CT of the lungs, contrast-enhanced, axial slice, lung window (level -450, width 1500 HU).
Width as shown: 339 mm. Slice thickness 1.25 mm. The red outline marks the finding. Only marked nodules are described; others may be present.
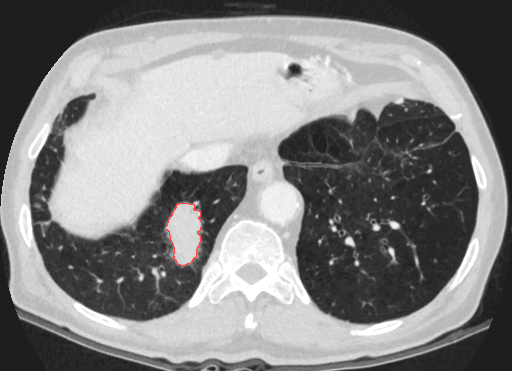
On this image: There is a solid mass in the right basal lung, measuring about 4.0 x 2.3 cm.